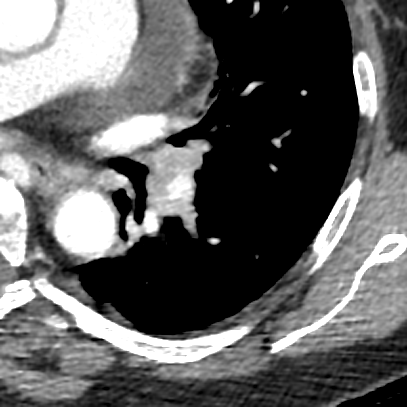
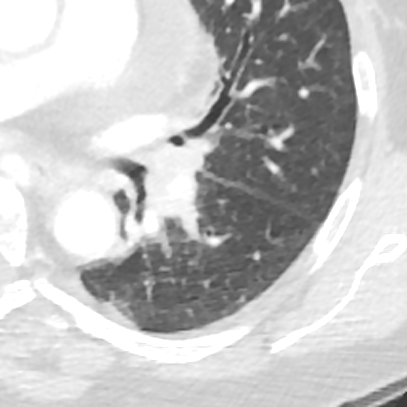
Thoracic CT, enlarged axial slice, mediastinal window, then lung window.
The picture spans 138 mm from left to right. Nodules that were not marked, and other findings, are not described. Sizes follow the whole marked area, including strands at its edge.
On this image: There is an irregular solid mass in the lung, abutting the mediastinal or hilar structures, measuring about 3.7 x 3.2 cm. It is dense throughout, with no ground-glass part. It is of soft-tissue attenuation, about 120 HU.
IMPRESSION: 3.7 cm solid mass in the lung.